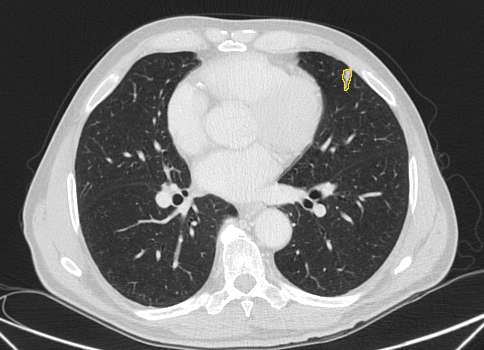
Chest CT, contrast-enhanced, axial image at the level of the middle lung zones, lung window (level -450, width 1500 HU).
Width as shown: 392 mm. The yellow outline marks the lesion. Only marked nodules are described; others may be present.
This slice shows a solid nodule of about 1.6 x 0.6 cm in the left mid lung, anteriorly.